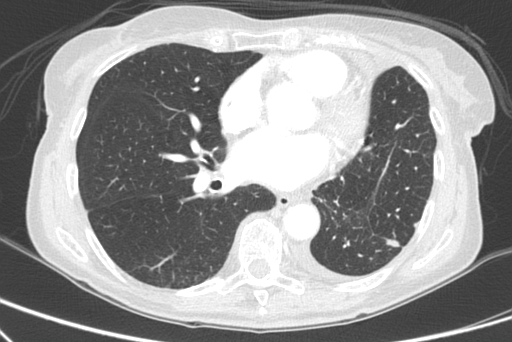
Thoracic CT, an overview slice, then enlarged views.
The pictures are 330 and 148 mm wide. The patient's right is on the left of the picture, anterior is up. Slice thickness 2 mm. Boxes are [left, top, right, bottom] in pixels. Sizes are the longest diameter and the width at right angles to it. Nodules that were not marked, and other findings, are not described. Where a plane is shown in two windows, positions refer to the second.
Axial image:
There is a solid nodule in the left lung, posteriorly, measuring about 10 by 7 mm. Location on the image: [386, 239, 400, 247].
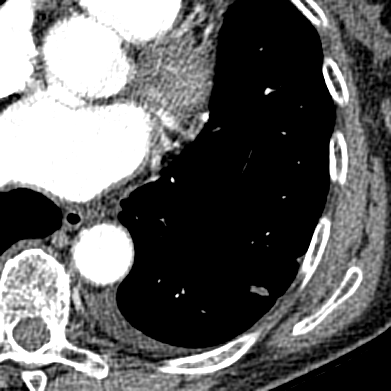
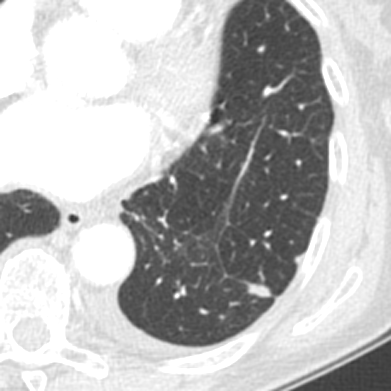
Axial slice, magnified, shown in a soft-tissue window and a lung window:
The nodule measures about 10 by 7 mm here. Its bounding box is [248, 283, 272, 298].
Impression: Solid nodule in the left lung, up to 10 mm on these images.